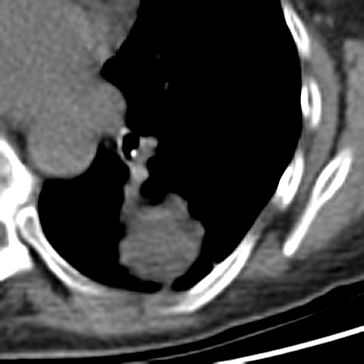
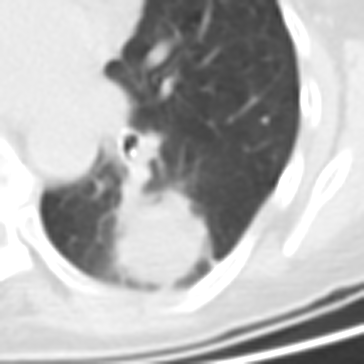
Chest CT, magnified transverse slice, shown in a soft-tissue window and a lung window.
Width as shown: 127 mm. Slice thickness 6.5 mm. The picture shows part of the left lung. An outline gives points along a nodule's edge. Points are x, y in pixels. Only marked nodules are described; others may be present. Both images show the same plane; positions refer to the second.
Description: A solid lung mass is seen in the left lung; it measures about 40 by 36 mm on this slice. It is of uniform soft-tissue density and hides the vessels within it. Its edge follows (122, 193) (115, 213) (111, 253) (115, 264) (129, 278) (142, 285) (173, 285) (183, 282) (214, 261) (211, 227) (204, 213) (197, 209) (180, 189) (147, 189) (141, 185) (131, 185).
Summary: 40 mm solid lung mass in the left lung.